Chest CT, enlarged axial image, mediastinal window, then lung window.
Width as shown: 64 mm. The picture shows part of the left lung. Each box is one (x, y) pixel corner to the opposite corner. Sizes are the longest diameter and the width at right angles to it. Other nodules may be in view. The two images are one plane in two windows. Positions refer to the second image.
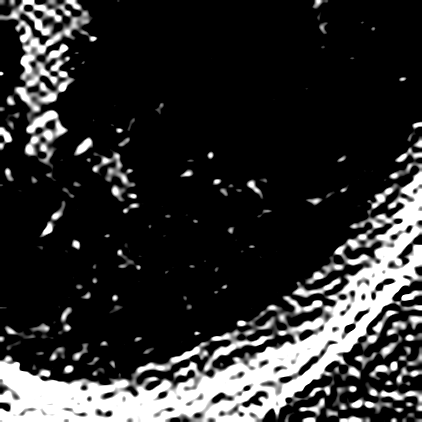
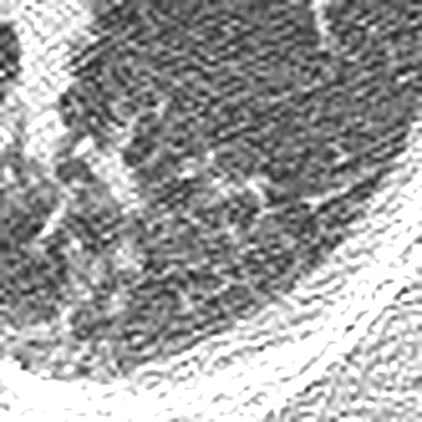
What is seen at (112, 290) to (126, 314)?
Nodule in the left lung, peripheral, about 4 mm.